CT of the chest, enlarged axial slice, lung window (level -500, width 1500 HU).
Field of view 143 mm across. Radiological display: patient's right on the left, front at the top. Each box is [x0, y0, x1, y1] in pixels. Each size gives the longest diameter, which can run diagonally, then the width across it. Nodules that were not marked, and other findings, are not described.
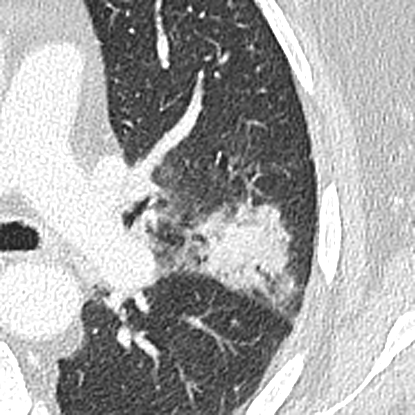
Solid mass in the lung, close to the pleura, about 42 by 33 mm. Location on the image: [180, 203, 297, 306]. A lung mass over 3 cm is treated as cancer until proven otherwise and usually needs PET/CT and tissue sampling.